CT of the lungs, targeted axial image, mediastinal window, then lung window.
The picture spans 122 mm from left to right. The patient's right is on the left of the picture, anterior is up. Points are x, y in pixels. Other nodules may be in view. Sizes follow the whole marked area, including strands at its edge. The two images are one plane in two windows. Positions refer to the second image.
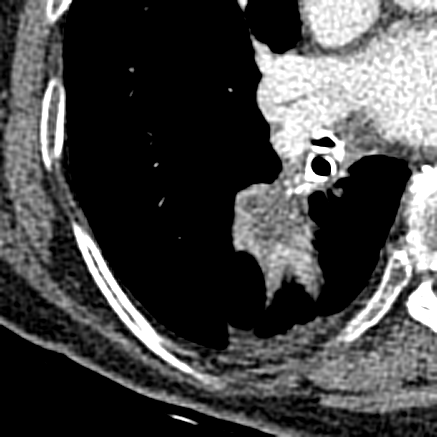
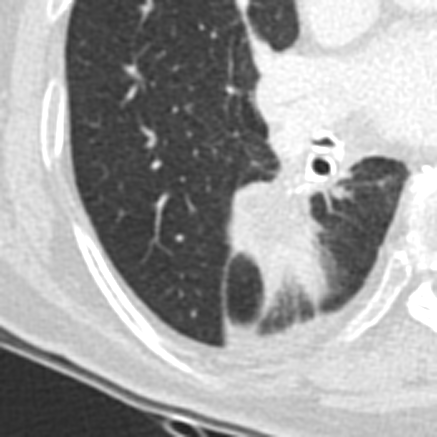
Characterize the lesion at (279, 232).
Irregular solid mass, about 3.8 x 2.6 cm. It is of uniform soft-tissue density and hides the vessels within it. On the soft-tissue window it remains visible, about 60 HU.